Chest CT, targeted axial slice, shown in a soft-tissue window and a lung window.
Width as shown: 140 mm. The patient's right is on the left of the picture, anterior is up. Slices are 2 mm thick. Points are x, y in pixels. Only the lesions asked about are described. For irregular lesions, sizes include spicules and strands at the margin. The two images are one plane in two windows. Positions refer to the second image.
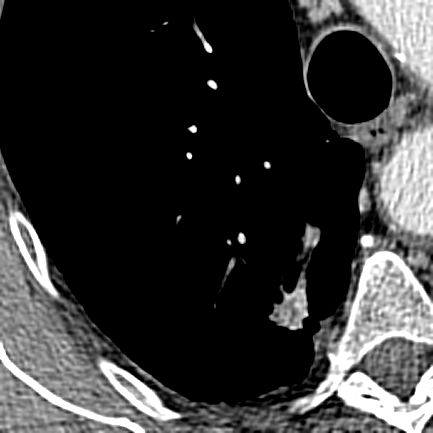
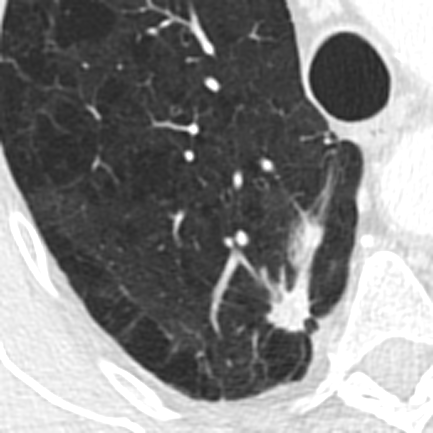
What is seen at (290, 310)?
Group of merging nodules or irregular mass, about 4.1 x 1.8 cm.